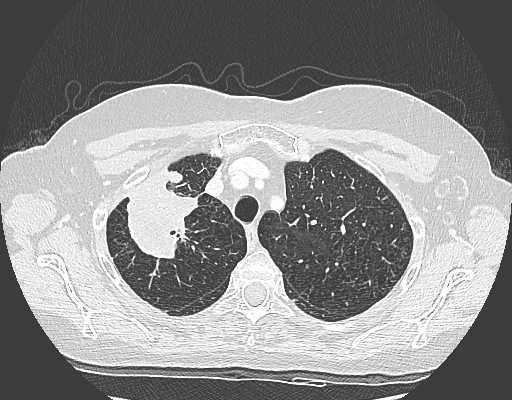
CT of the chest, contrast-enhanced, axial slice, lung window (level -600, width 1600 HU).
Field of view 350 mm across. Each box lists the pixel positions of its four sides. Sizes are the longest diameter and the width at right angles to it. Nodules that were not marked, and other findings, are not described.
Solid mass in the right lung, about 61 by 48 mm. Location on the image: left=127, top=171, right=197, bottom=258.